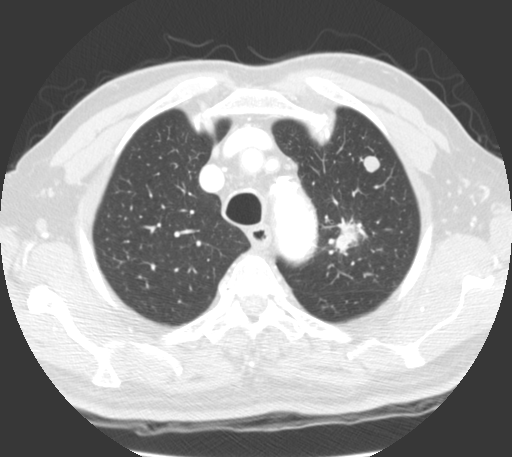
Thoracic CT, transverse slice, lung window (level -600, width 1500 HU).
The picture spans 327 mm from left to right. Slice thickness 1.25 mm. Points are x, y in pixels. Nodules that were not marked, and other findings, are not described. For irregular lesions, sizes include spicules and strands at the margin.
Two nodules are seen on this slice. (1) 24 x 20 mm solid mass in the apical zone of the left lung, at (349, 232). (2) Solid nodule, 13 x 12 mm, in the upper zone of the left lung, anteriorly, at (372, 164).